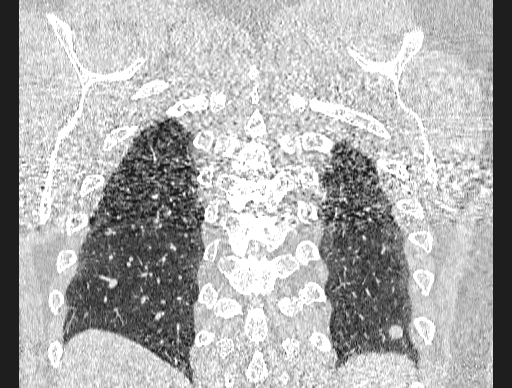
Thoracic CT, coronal reformatted image, lung window.
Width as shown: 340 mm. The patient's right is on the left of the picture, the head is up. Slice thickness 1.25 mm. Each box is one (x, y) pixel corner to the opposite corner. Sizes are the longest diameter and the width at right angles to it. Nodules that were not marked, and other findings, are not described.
{"findings": "This plane shows a solid nodule of about 11 x 10 mm in the left basal lung.", "appearance": "It is dense throughout, with no ground-glass part.", "position": "It lies within (390, 326) to (403, 338).", "impression": "11 mm solid nodule in the basal zone of the left lung."}